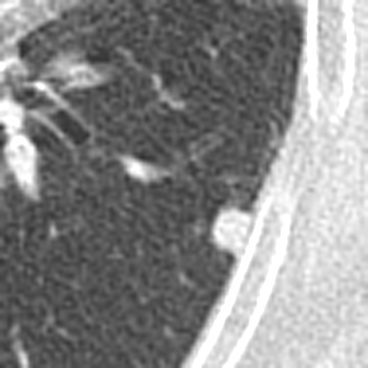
CT of the chest, axial slice, magnified, lung window.
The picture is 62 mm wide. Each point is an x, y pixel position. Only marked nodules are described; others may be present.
Rounded solid nodule in the lung, against the costal pleura, about 0.8 x 0.8 cm. It is of uniform soft-tissue density and hides the vessels within it. Position: (229, 233).